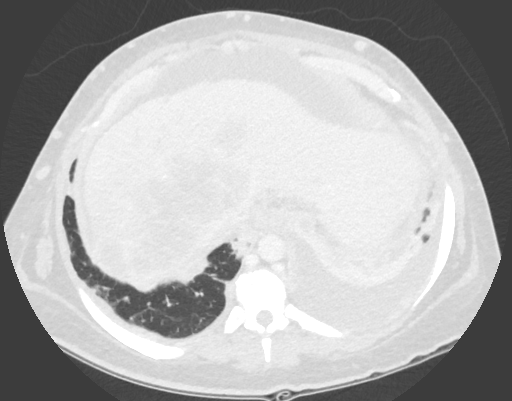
CT of the chest, transverse slice, lung window.
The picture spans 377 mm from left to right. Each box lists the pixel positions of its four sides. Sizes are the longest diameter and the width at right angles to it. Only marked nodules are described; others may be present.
A nodule is seen in the lung, against the costal pleura; it measures about 1.2 x 1.2 cm on this slice. Position: left=232, top=243, right=248, bottom=258.